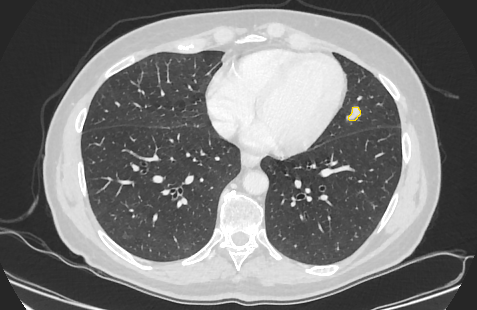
Thoracic CT, transverse slice, lung window (level -500, width 1500 HU).
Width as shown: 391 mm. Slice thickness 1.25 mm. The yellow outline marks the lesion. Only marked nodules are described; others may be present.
On this image: This slice shows a solid pulmonary nodule of about 11 x 7 mm in the left lower lung.